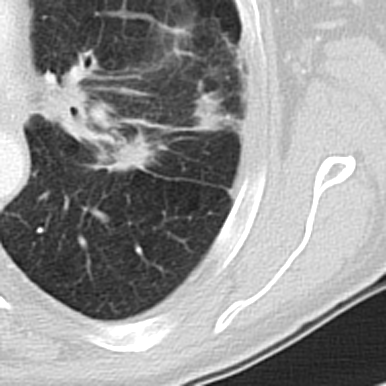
Thoracic CT, axial image, magnified, lung window settings.
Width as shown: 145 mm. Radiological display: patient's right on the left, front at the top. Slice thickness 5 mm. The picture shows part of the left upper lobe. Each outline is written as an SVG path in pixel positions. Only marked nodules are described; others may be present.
On this image: This slice shows two pulmonary nodules. (1) 1.7 x 1.1 cm solid nodule in the left upper lobe, outline M155 151L152 146L144 142L124 144L115 151L113 164L115 168L125 172L143 169L155 160Z. (2) 1.6 x 1.2 cm solid nodule in the left upper lobe, outline M199 94L193 104L195 123L204 130H218L225 121V112L219 100L209 92Z.
Conclusion: Multiple pulmonary nodules, up to 1.7 cm here.